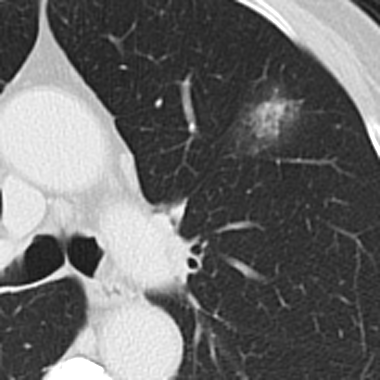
Thoracic CT, series of three enlarged axial images, cranial to caudal, lung window (level -450, width 1500 HU).
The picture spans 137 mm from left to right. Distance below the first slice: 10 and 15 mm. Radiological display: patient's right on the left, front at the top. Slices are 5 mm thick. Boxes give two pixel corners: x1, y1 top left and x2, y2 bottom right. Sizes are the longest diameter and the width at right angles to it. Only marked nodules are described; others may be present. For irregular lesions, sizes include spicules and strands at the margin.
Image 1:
Cluster of touching nodules or irregular nodule in the lung, about 2.2 x 1.6 cm. Its bounding box is x1=252 y1=88 x2=305 y2=138.
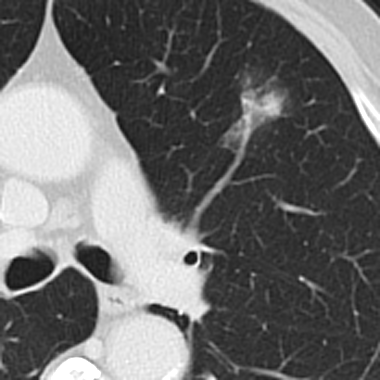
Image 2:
There is a nodule in the lung, measuring about 1.7 x 1.1 cm. Position: x1=250 y1=93 x2=283 y2=133.
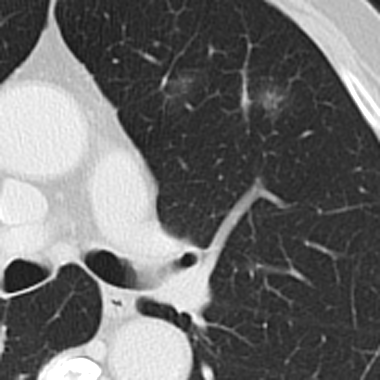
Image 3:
This slice shows two pulmonary nodules. (1) 0.8 x 0.7 cm nodule, within x1=174 y1=76 x2=196 y2=94. (2) Nodule, 1.1 x 0.9 cm, within x1=261 y1=85 x2=286 y2=112.
Summary: These slices show multiple nodules.